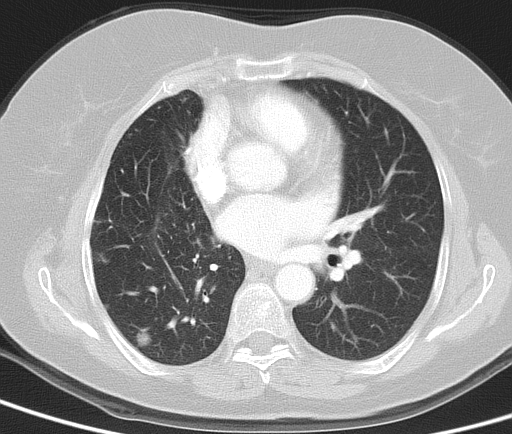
CT of the lungs with intravenous contrast, series of six axial images, cranial to caudal, lung window (level -450, width 1500 HU).
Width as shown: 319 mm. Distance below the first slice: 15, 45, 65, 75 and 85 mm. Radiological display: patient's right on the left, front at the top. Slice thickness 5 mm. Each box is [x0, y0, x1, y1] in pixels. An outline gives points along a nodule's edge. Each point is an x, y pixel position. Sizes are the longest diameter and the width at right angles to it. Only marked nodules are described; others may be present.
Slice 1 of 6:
This slice shows a rounded solid nodule of about 11 x 11 mm in the right lung, posterior. Outline: 139,331 137,336 137,345 145,346 151,343 151,336 148,332.
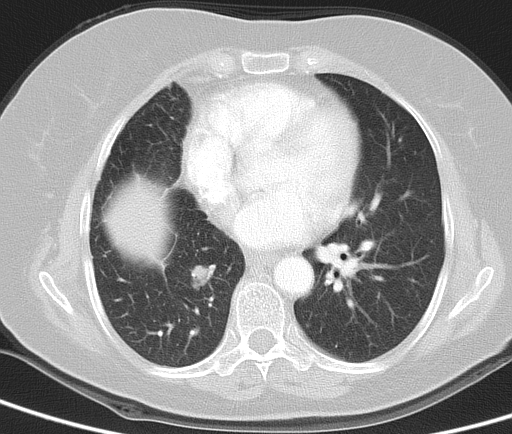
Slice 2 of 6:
A solid nodule is seen in the right lower lobe, away from the chest wall; it measures about 16 x 12 mm on this slice. Outline: 204,266 197,266 192,270 191,285 194,290 201,289 210,276 210,271.
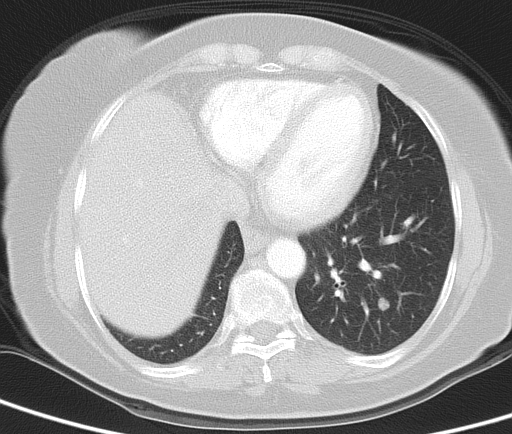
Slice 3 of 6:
This slice shows a nodule of about 10 x 9 mm in the left lower zone, posteriorly, surrounded by aerated lung. Outline: 380,297 377,307 380,311 385,311 390,308 391,305 386,298.
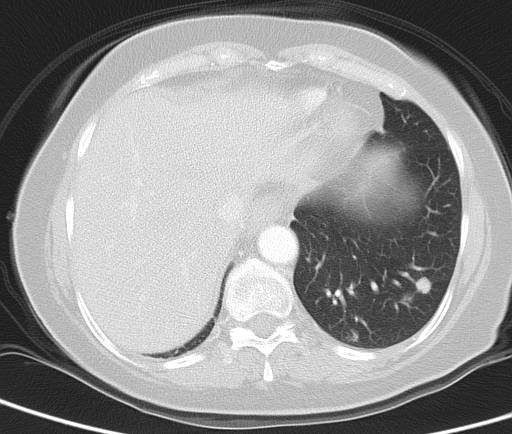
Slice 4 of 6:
There is a nodule in the left lower lung, posteriorly, peripheral, measuring about 12 x 10 mm. Distance to the pleura is about 8 mm. Its edge follows 421,277 415,281 415,288 420,292 426,293 432,287 428,278.
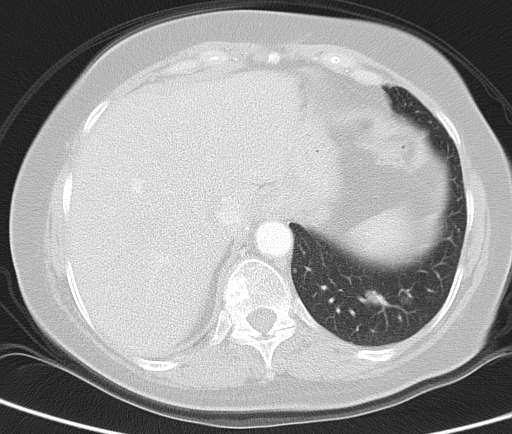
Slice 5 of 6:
There are two pulmonary nodules on this slice. (1) 3 mm nodule in the lower zone of the left lung, abutting the pleura, at (294, 269). (2) 10 x 7 mm solid nodule in the left lower lobe, posteriorly, outline 367,294 368,300 373,304 378,304 381,302 381,298 372,291.
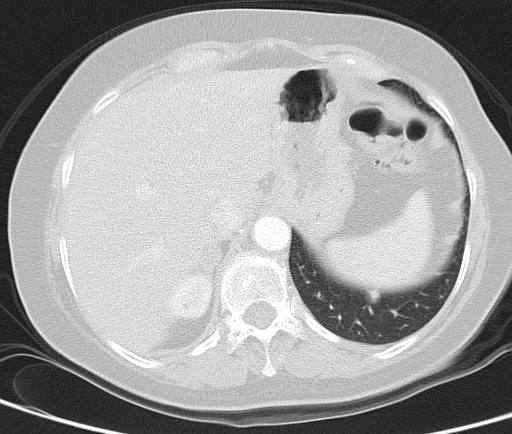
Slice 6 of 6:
A solid nodule is seen in the left lower lobe, posteriorly; it measures about 9 x 7 mm on this slice. Position: [368, 293, 380, 303].
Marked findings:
These slices show multiple nodules in both lungs.